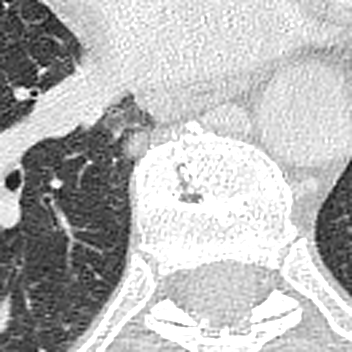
Thoracic CT, series of six magnified axial images, cranial to caudal, lung window settings.
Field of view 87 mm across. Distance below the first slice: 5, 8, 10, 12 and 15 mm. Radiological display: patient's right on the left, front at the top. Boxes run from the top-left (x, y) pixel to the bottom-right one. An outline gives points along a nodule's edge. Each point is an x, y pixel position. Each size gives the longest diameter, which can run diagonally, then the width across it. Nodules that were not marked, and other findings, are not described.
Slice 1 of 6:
This slice shows a solid nodule of about 0.7 x 0.5 cm in the lung. It is larger on the slices below. Its bounding box is (124, 134) to (144, 160).
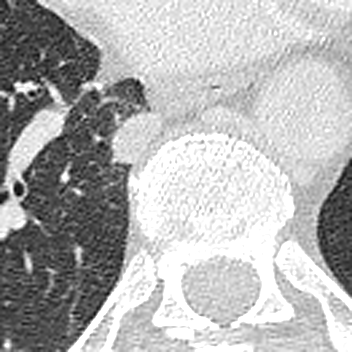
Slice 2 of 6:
There is a solid nodule in the lung, measuring about 1.5 x 0.8 cm. It is dense throughout, with no ground-glass part. It lies within (113, 116) to (160, 162).
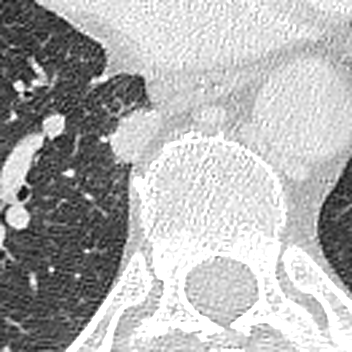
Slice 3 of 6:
An ovoid solid nodule is seen in the lung; it measures about 1.4 x 0.9 cm on this slice. It lies within (113, 113) to (160, 163).
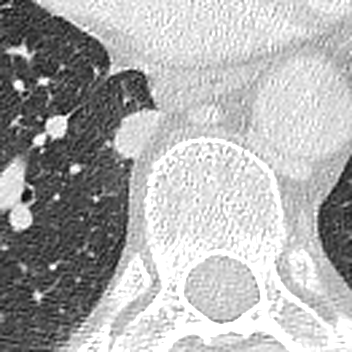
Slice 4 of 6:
There is an ovoid solid nodule in the lung, measuring about 1.4 x 0.9 cm. It lies within (113, 110) to (160, 158).
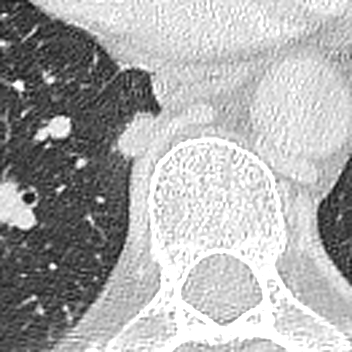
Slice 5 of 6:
A solid nodule is seen in the lung; it measures about 1.3 x 0.6 cm on this slice. It lies within (118, 113) to (152, 158).
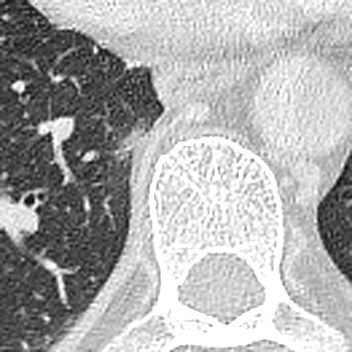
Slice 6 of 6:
This slice shows a solid nodule of about 1.1 x 0.4 cm in the lung. It is larger on the slices above. Outline: 143,121 138,121 121,143 117,157 130,152 144,138 147,125.
Summary: Solid nodule in the lung. It has a volume of about 1.2 mL and a craniocaudal extent of 16 mm.